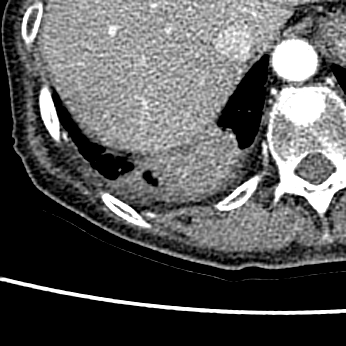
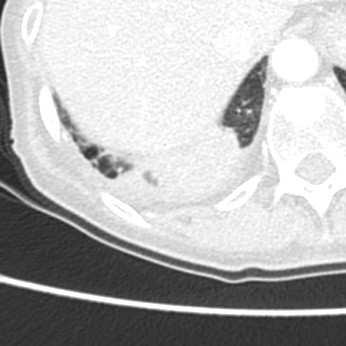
Thoracic CT, targeted axial image, mediastinal window, then lung window.
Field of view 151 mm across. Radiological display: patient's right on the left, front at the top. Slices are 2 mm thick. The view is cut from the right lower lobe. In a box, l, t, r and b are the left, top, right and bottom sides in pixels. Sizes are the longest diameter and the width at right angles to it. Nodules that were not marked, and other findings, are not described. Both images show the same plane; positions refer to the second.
This slice shows a solid lesion of about 62 by 31 mm in the right lower lobe. It is dense throughout, with no ground-glass part. On the soft-tissue window it remains visible, about 60 HU. Position: l=113, t=122, r=249, b=204.